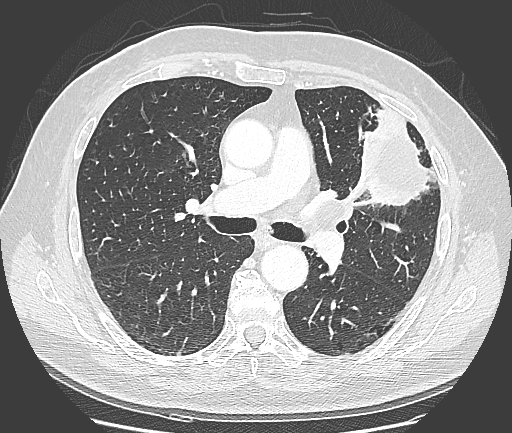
CT of the chest, contrast-enhanced, transverse slice, lung window settings.
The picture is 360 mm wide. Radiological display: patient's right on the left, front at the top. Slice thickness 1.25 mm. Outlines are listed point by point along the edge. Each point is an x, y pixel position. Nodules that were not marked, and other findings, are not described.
There is a solid mass in the left mid lung, anterior, measuring about 74 by 52 mm. Its edge follows (381, 104) (376, 129) (366, 134) (361, 175) (371, 202) (404, 206) (429, 189) (436, 173) (419, 161) (422, 150) (407, 133) (405, 119).